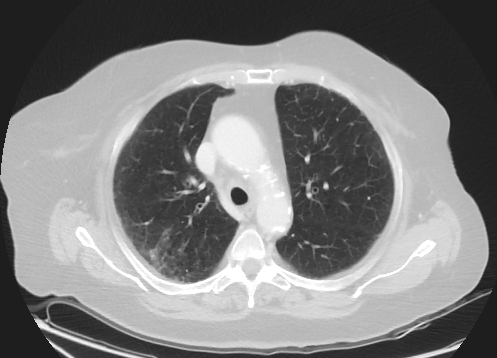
Chest CT with intravenous contrast, four axial slices from top to bottom, lung window.
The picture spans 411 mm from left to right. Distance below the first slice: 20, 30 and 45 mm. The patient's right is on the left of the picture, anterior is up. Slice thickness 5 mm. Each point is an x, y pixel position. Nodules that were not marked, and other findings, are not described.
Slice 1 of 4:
No nodule is recorded at this level.
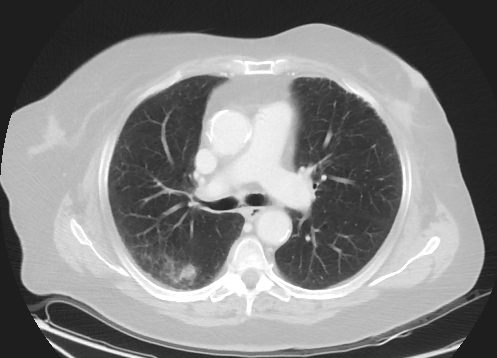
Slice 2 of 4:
There is a solid mass in the right mid lung, posterior, measuring about 1.8 x 1.3 cm. Position: (188, 274).
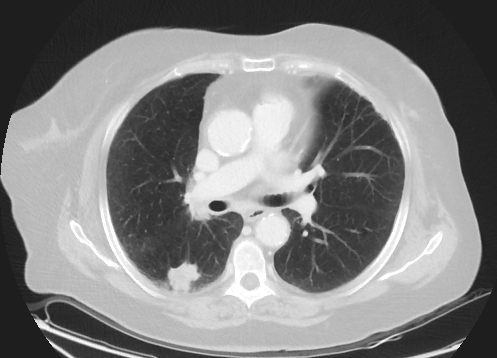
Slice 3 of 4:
A solid mass is seen in the mid zone of the right lung, posteriorly; it measures about 2.9 x 2.4 cm on this slice. It is of uniform soft-tissue density and hides the vessels within it. It lies at (181, 278).
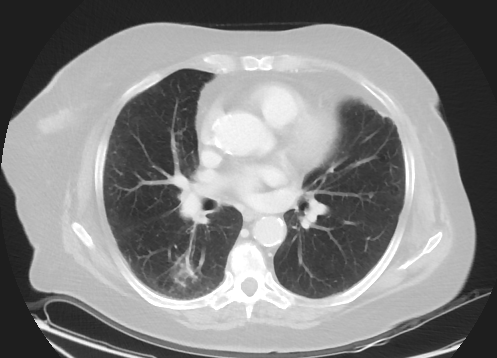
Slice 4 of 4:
There are two pulmonary nodules on this slice. (1) 2.5 x 2.1 cm solid mass in the right mid zone, posterior, at (186, 270). (2) 2.2 x 1.9 cm solid mass in the right lung, at (192, 208).
Impression: Two nodules are seen on these slices in the right lung.